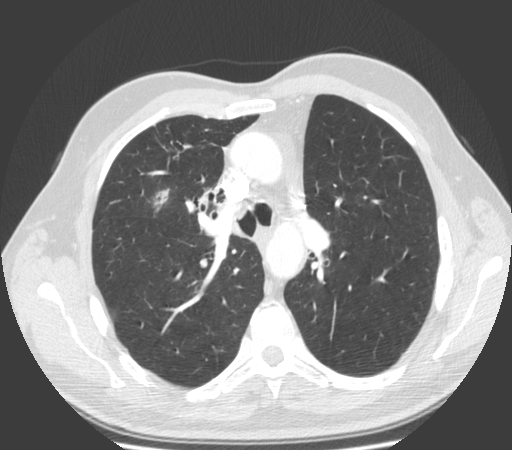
Chest CT, contrast-enhanced, transverse slice, lung window settings.
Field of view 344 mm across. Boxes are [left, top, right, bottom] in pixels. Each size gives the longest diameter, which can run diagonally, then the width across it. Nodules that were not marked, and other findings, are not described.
- Findings: Subsolid nodule in the right lung, about 2.3 x 1.0 cm.
- Position: It lies within [152, 188, 170, 218].